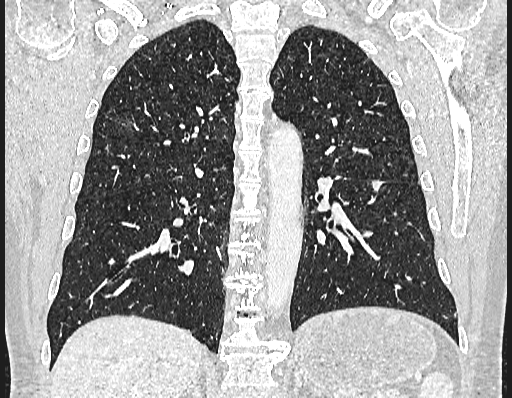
CT of the lungs with intravenous contrast, coronal reformatted image, lung window (level -450, width 1500 HU).
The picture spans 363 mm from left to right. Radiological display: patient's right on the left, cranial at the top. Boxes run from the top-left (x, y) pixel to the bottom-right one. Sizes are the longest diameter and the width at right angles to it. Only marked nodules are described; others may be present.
Solid nodule in the left mid zone, about 7 mm. Location on the image: (372, 180) to (381, 189).